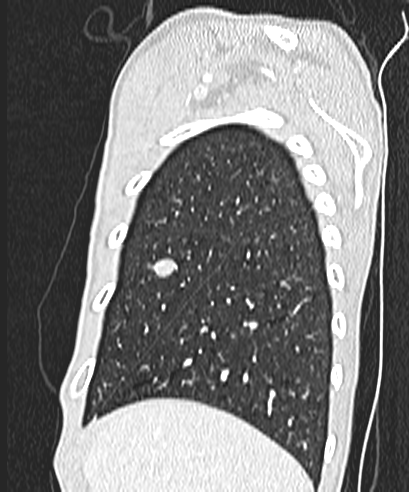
CT of the chest, contrast-enhanced, sagittal reformat, lung window (level -500, width 1500 HU).
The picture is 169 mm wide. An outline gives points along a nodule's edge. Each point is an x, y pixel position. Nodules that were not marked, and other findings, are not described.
Findings: A solid nodule is seen in the lung; it measures about 1.0 x 0.8 cm on this plane. Its outline runs through 159,260 154,266 155,273 161,277 167,277 175,267 174,260.